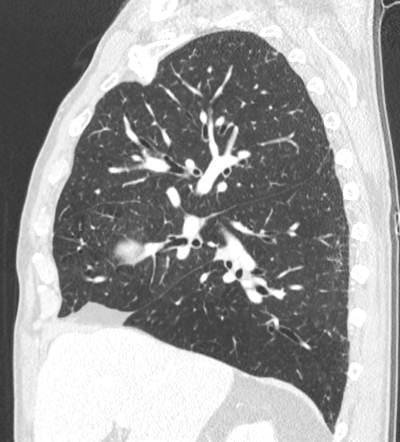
Chest CT, sagittal reconstruction, lung window (level -600, width 1500 HU).
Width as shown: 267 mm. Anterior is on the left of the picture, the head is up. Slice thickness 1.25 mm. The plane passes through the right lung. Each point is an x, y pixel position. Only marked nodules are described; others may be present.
This plane shows a pulmonary nodule of about 3 mm in the apical zone of the right lung, posterior. It lies at (273, 53).